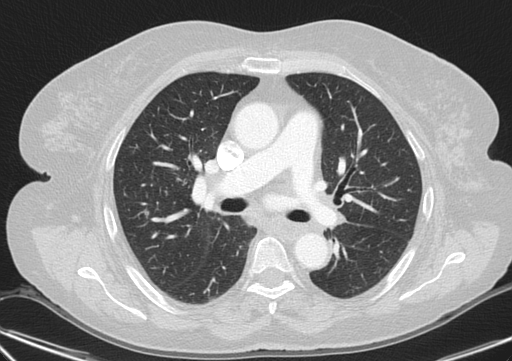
Thoracic CT with intravenous contrast, transverse slice, lung window (level -450, width 1500 HU).
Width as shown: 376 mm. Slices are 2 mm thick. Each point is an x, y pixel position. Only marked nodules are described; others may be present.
{"findings": "Lung nodule in the mid zone of the right lung, about 3 mm. It is larger on the slices above.", "position": "(147, 213)."}